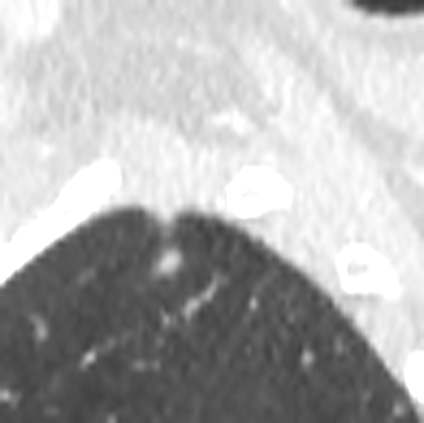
Thoracic CT, sagittal reformatted image, magnified, lung window settings.
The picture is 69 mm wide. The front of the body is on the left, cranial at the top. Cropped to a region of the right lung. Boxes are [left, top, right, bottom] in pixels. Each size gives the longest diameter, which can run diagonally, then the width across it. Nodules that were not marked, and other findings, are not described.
{"findings": "Pulmonary nodule in the right lung, about 5 x 3 mm.", "position": "[157, 254, 182, 276]."}